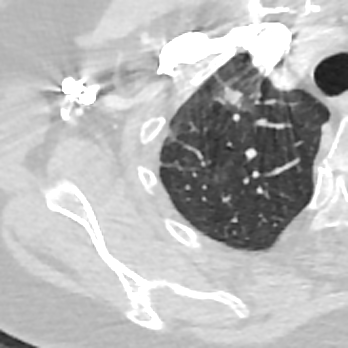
Thoracic CT, series of seven enlarged axial images, cranial to caudal, lung window.
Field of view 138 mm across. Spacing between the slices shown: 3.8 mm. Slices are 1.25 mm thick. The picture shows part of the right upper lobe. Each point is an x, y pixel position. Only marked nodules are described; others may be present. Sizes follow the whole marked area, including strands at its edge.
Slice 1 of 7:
There is a solid pulmonary nodule in the right upper lobe, measuring about 0.8 x 0.6 cm. Position: (233, 97).
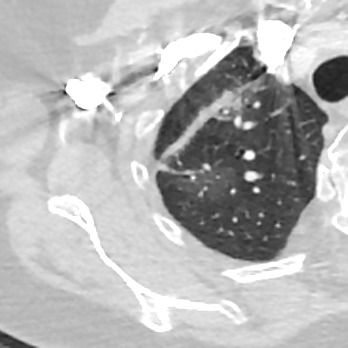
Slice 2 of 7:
Elongated, band-like lesion in the right upper lobe, about 4.1 x 0.9 cm.
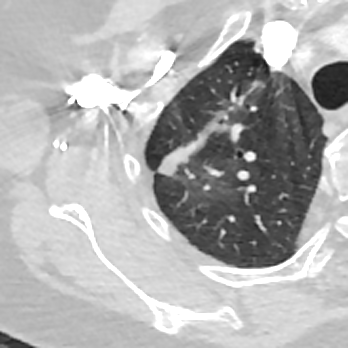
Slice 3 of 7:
Elongated, band-like lesion in the right upper lobe, about 3.7 x 0.9 cm.
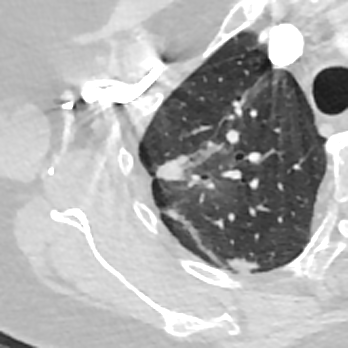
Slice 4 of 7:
Two nodules are seen on this slice. (1) 1.8 x 1.1 cm solid pulmonary nodule in the right upper lobe, at (174, 171). (2) 1.4 x 0.5 cm solid pulmonary nodule in the right lung, at (240, 265).
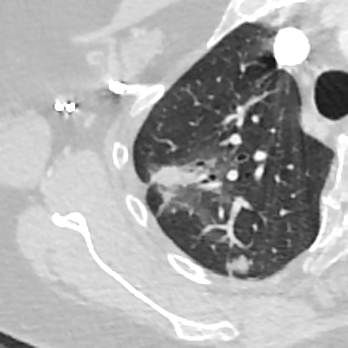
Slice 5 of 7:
This slice shows two pulmonary nodules. (1) 1.9 x 1.0 cm solid pulmonary nodule in the right upper lobe, at (168, 176). (2) 1.2 x 0.8 cm solid pulmonary nodule in the right lung, abutting the pleura, at (241, 265).
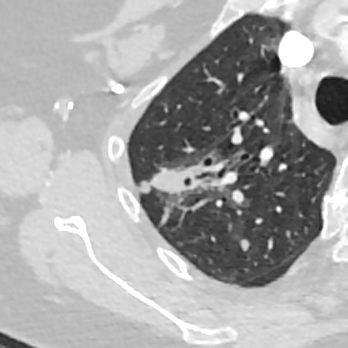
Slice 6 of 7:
This slice shows at least two nodules. (1) Cluster of touching nodules or irregular nodule, 2.9 x 1.2 cm, in the right upper lobe, at (174, 182). (2) Solid pulmonary nodule, 0.5 x 0.4 cm, in the right lung, at (246, 247).
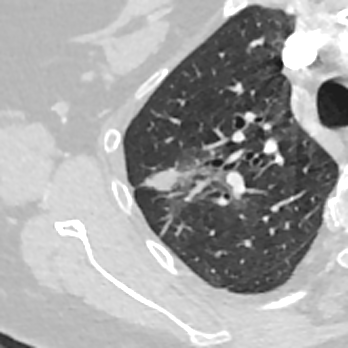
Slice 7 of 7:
Solid pulmonary nodule in the right upper lobe, about 2.0 x 0.8 cm.
IMPRESSION: Multiple pulmonary lesions in the right lung.